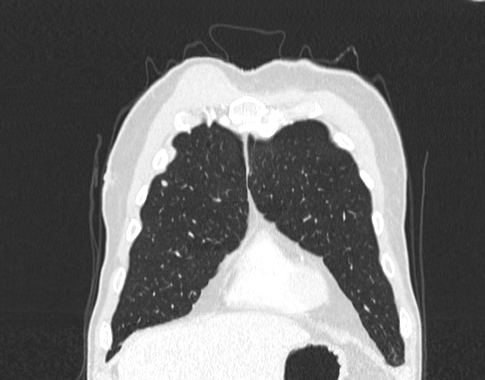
Thoracic CT, coronal reformat, lung window (level -550, width 1400 HU).
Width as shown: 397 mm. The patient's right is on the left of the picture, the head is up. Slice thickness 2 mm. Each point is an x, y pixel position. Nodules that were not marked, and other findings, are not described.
There is a nodule in the right mid lung, measuring about 7 mm. It lies at (164, 183).